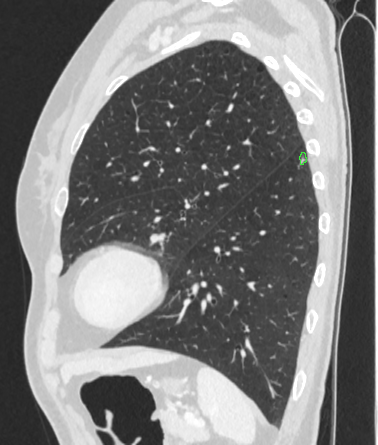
Thoracic CT with intravenous contrast, sagittal reconstruction, lung window (level -500, width 1500 HU).
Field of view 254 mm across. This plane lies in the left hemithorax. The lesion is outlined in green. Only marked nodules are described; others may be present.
There is a pulmonary nodule in the left lung, posteriorly, measuring about 7 x 4 mm.